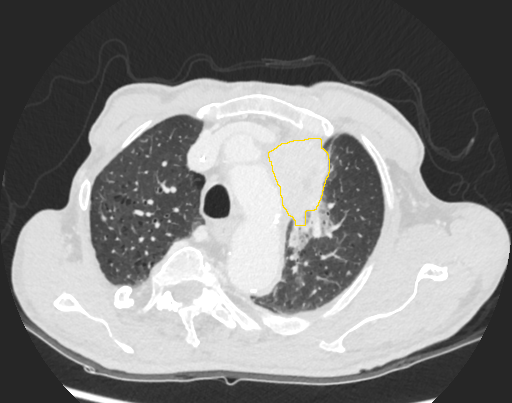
CT of the lungs, axial image, lung window (level -500, width 1500 HU).
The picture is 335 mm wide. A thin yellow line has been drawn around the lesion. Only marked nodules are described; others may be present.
- Findings: Solid mass in the left lung, anteriorly, about 5.8 x 4.1 cm.
- Impression: Solid mass in the left lung, 5.8 cm.